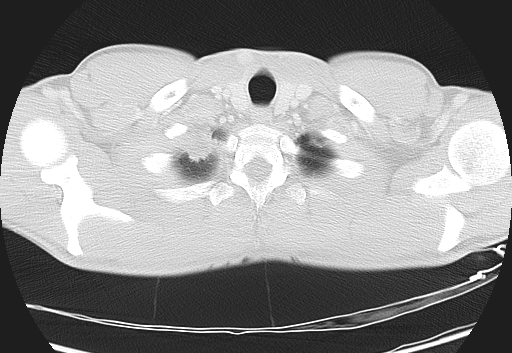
CT of the chest, five axial slices from top to bottom, lung window (level -450, width 1500 HU).
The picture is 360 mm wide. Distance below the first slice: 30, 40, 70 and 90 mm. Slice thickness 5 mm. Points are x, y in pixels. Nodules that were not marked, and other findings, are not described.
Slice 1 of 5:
This slice shows a solid mass of about 26 x 18 mm in the right upper lobe. Position: (199, 153).
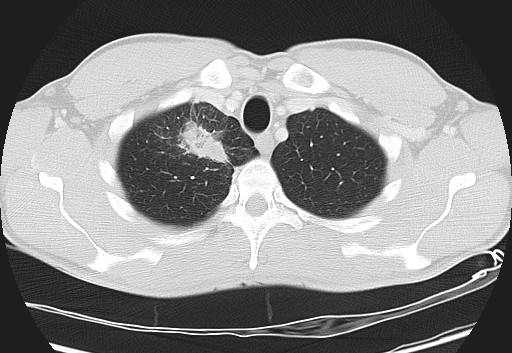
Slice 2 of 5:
The mass measures about 43 x 23 mm here. Position: (192, 139).
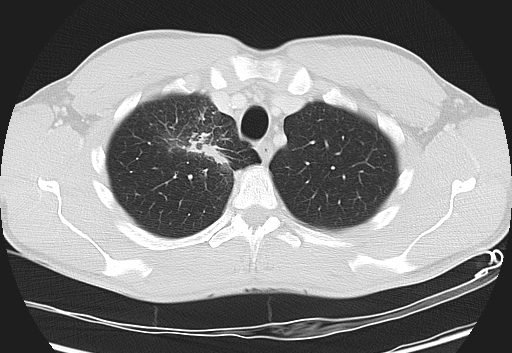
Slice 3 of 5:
It measures about 31 x 12 mm on this slice. Location on the image: (207, 151).
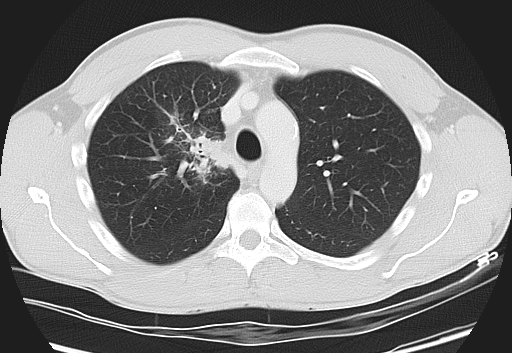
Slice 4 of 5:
The mass measures about 25 x 16 mm here. It lies at (215, 150).
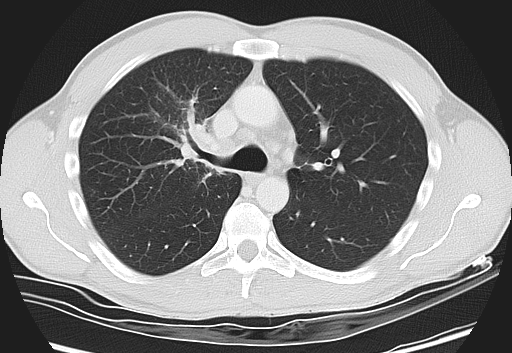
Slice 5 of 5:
No nodule is recorded at this level.
Summary: Solid mass in the right upper lobe, up to 43 mm on these images.